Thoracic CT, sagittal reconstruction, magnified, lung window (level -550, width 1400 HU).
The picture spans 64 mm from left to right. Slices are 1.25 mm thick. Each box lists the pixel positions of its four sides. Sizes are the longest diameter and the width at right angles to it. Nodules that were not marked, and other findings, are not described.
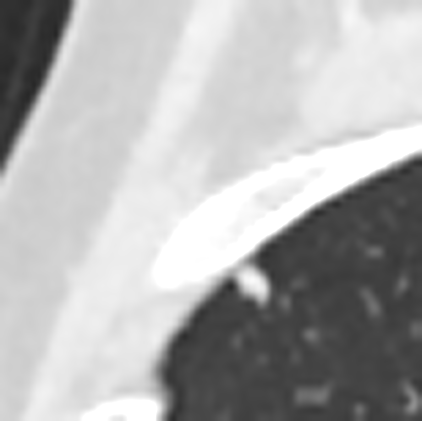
On this image: Nodule in the lung, about 7 mm. Its bounding box is left=234, top=264, right=273, bottom=304.
IMPRESSION: 7 mm nodule in the lung.